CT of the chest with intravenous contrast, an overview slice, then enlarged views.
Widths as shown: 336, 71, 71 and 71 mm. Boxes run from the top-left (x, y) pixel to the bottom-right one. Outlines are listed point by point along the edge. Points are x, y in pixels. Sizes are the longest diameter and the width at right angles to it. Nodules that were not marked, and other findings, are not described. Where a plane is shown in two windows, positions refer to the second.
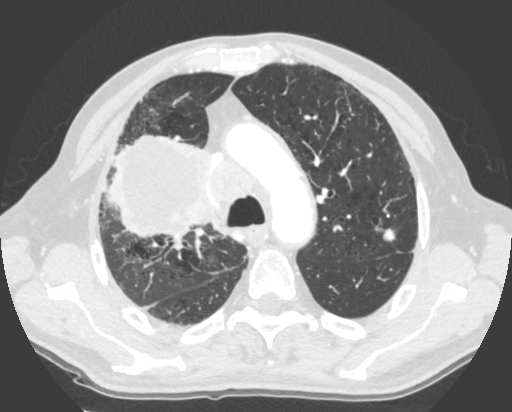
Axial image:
There is a solid nodule in the left upper lobe, measuring about 9 mm. It lies within (383, 229) to (394, 240).
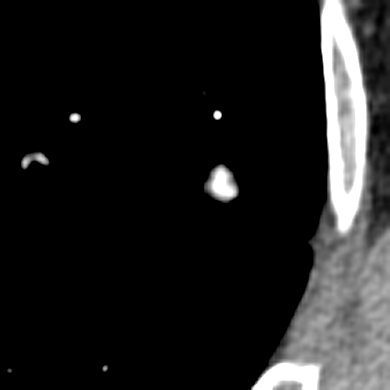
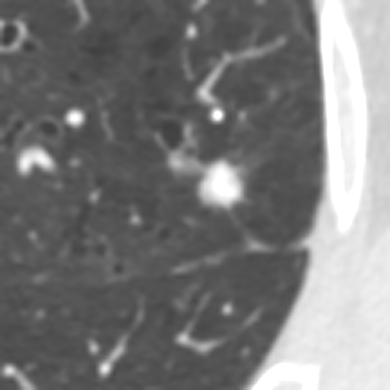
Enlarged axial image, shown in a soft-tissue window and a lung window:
It measures about 9 mm on this slice. Its edge follows 241,175 225,163 207,170 199,203 230,204 241,195.
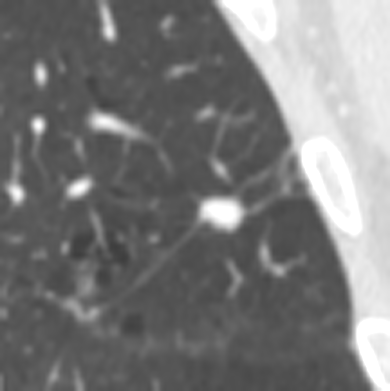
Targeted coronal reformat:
It measures about 7 mm on this plane. Its outline runs through 208,204 205,217 232,230 240,218 239,199 217,198.
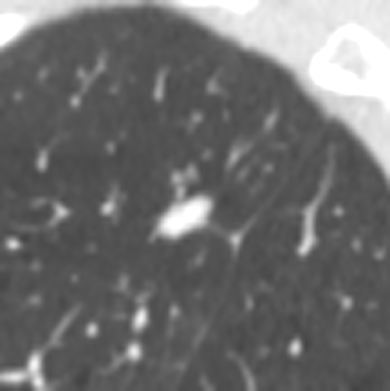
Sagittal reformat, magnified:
The nodule measures about 10 x 6 mm here. Outline: 207,200 179,204 162,218 161,229 188,230 203,224.
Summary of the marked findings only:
Solid nodule in the left upper lobe. It has a volume of about 180 mm³ and a craniocaudal extent of 6 mm.